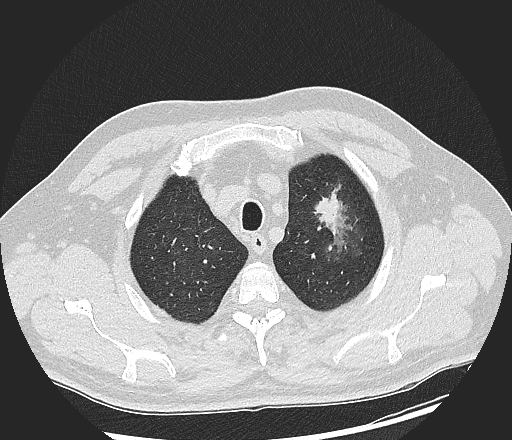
Chest CT, transverse slice, lung window.
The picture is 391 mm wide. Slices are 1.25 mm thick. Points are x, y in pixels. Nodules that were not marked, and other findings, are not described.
{"findings": "This slice shows a solid nodule of about 24 x 22 mm in the left lung.", "appearance": "It is of uniform soft-tissue density and hides the vessels within it.", "position": "(331, 211).", "impression": "Left lung: solid nodule, 24 mm."}